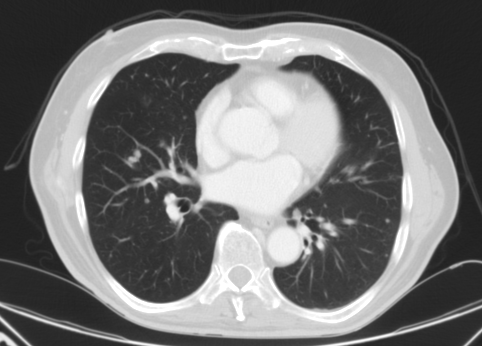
CT of the chest, whole-chest slice followed by magnified views.
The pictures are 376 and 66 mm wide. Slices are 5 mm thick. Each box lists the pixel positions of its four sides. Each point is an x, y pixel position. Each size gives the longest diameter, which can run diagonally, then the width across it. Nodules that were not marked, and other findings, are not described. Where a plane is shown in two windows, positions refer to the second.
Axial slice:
Four nodules are seen on this slice. (1) 1.2 x 0.9 cm nodule in the right lung, surrounded by aerated lung, within left=128, top=149, right=142, bottom=163. (2) Nodule, 0.5 x 0.5 cm, in the right lung, away from the chest wall, within left=144, top=199, right=150, bottom=204. (3) Nodule, 0.3 x 0.3 cm, in the left lower lung, posterior, at (386, 255). (4) Nodule, 0.4 x 0.4 cm, in the left lower lung, peripheral, at (386, 221).
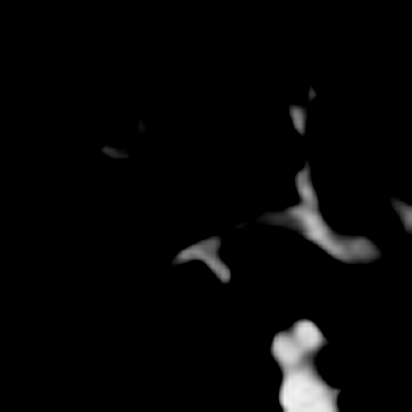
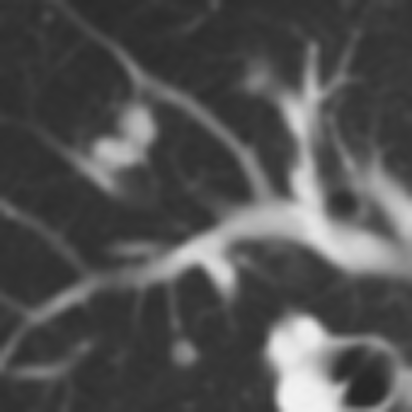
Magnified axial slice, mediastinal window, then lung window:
Two nodules are seen on this slice. (1) Nodule, 1.2 x 0.9 cm, away from the chest wall, within left=92, top=102, right=164, bottom=173. (2) 0.5 x 0.5 cm nodule, surrounded by aerated lung, within left=170, top=344, right=203, bottom=372.
Impression: Multiple pulmonary nodules in both lungs.